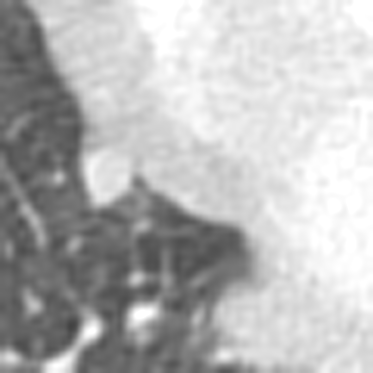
Chest CT, magnified axial slice, lung window settings.
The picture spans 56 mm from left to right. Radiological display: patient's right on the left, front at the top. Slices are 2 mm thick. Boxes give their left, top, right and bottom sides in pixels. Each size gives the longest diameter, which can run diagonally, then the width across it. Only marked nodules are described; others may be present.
- Findings: There is a solid nodule in the lung, measuring about 10 by 9 mm.
- Position: Its bounding box is left=81, top=149, right=136, bottom=210.